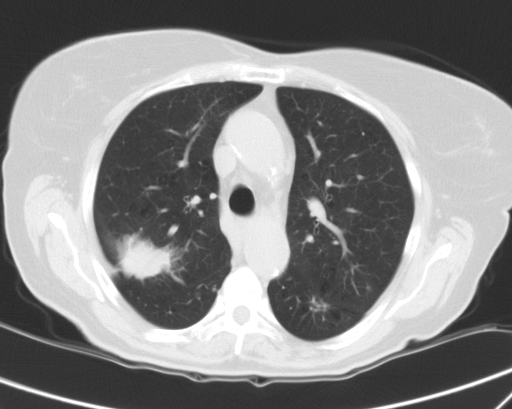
Thoracic CT, non-contrast, whole-chest slice followed by magnified views.
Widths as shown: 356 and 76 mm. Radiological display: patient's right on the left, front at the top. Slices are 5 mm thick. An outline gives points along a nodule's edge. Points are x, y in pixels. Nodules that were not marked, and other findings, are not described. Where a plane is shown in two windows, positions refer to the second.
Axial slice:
There are two pulmonary lesions on this slice. (1) Mass, 4.2 x 3.3 cm, in the right upper zone, posteriorly, close to the pleura, outline 118,241 118,255 115,267 122,276 146,281 161,273 168,273 171,270 169,250 157,247 150,238 141,236 139,232 135,232 130,235 124,235. (2) 1.5 x 1.0 cm nodule in the upper zone of the left lung, posterior, surrounded by aerated lung, outline 329,304 322,300 320,303 315,301 315,307 313,309 309,309 314,313 325,313 329,309.
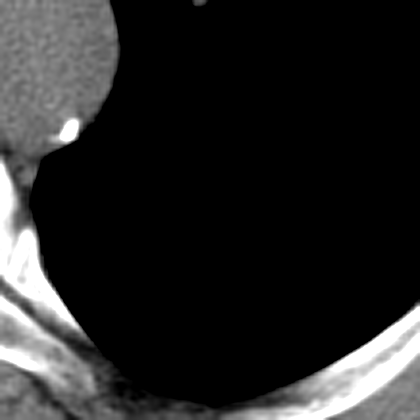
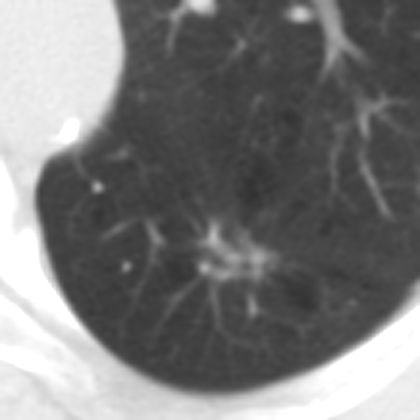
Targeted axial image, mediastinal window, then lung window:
A lobulated or irregular nodule is seen in the left upper zone, surrounded by aerated lung; it measures about 1.5 x 1.0 cm on this slice. Its outline runs through 276,252 247,235 238,247 222,239 219,264 198,272 218,288 259,288 276,271.
Conclusion: These slices show multiple lesions in both lungs.